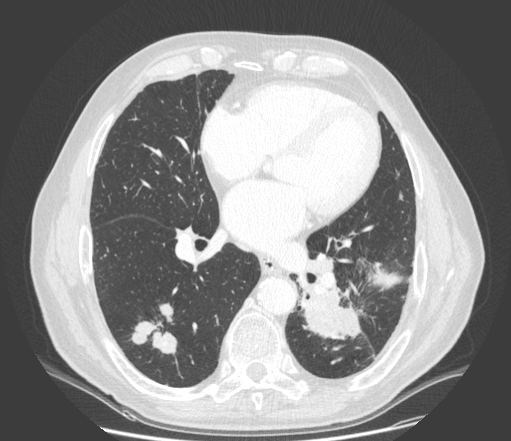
CT of the lungs with intravenous contrast, seven axial slices from top to bottom, lung window.
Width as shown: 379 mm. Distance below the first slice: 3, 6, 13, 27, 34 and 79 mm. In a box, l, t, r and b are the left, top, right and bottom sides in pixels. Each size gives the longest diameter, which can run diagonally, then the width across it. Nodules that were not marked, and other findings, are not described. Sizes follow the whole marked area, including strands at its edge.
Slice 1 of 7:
Four lesions are seen on this slice. (1) Solid mass, 37 x 24 mm, in the right lung, posterior, subpleural, within l=132, t=321, r=177, b=355. (2) 15 x 10 mm solid nodule in the right lung, posteriorly, subpleural, within l=159, t=303, r=173, b=322. (3) 49 x 38 mm mass in the left lung, posteriorly, within l=302, t=288, r=361, b=340. (4) 25 x 20 mm nodule in the left lung, posterior, within l=370, t=264, r=403, b=291.
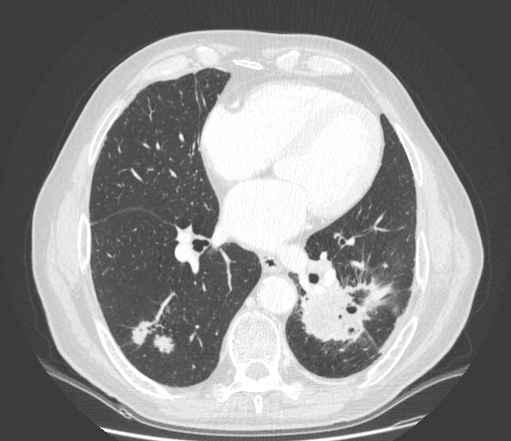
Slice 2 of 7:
There are three pulmonary lesions on this slice. (1) 21 x 13 mm solid nodule in the right lung, posteriorly, within l=132, t=322, r=153, b=345. (2) Solid nodule, 18 x 13 mm, in the right lung, posteriorly, within l=154, t=335, r=174, b=354. (3) 75 x 46 mm cavitating mass in the left lung, posterior, within l=301, t=280, r=392, b=342.
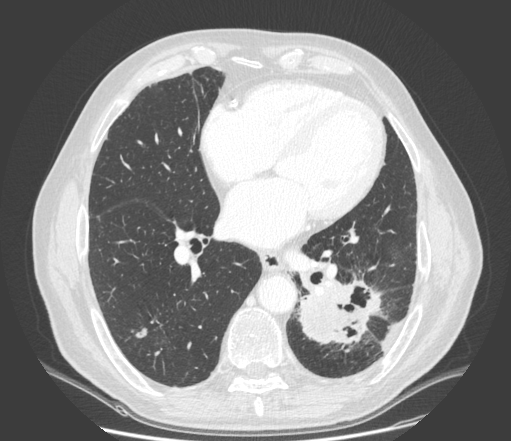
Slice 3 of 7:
A cavitating mass is seen in the left lung, posteriorly; it measures about 66 x 49 mm on this slice. There is cavitation within it. It lies within l=299, t=280, r=386, b=344.
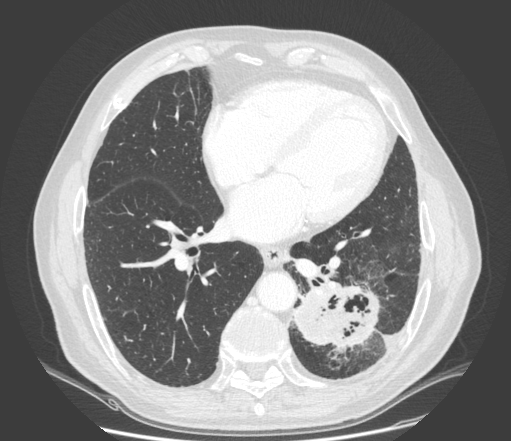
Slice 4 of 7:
There is a cavitating mass in the left lung, posteriorly, measuring about 63 x 52 mm. It contains an air-filled cavity. Its bounding box is l=295, t=282, r=378, b=349.
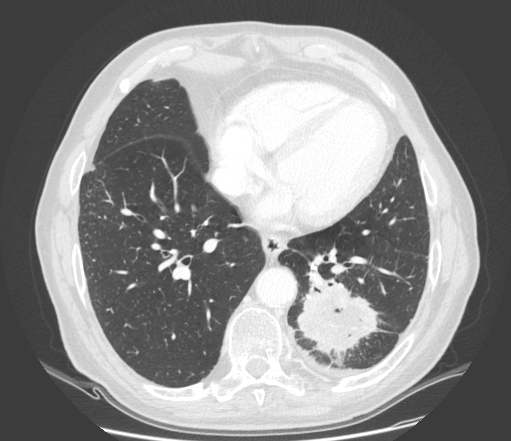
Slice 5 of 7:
A mass is seen in the left lung, posterior; it measures about 70 x 58 mm on this slice. It lies within l=297, t=274, r=377, b=364.
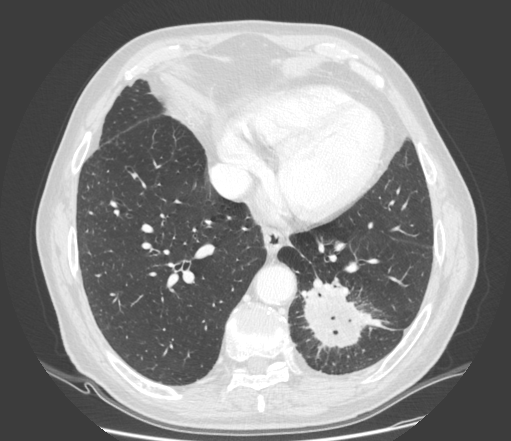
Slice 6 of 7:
Mass in the left lung, posteriorly, about 56 x 44 mm. Position: l=304, t=285, r=376, b=346.
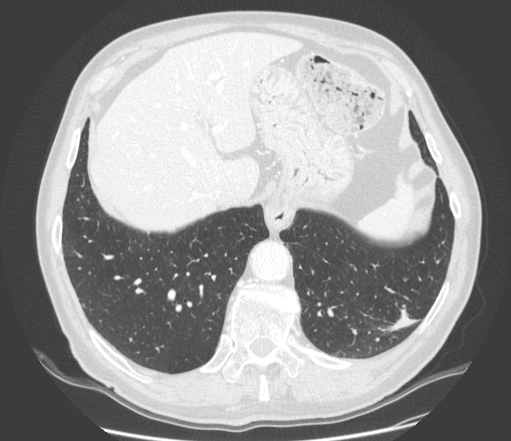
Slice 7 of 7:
No nodule is marked on this slice.
IMPRESSION: Multiple pulmonary lesions in both lungs.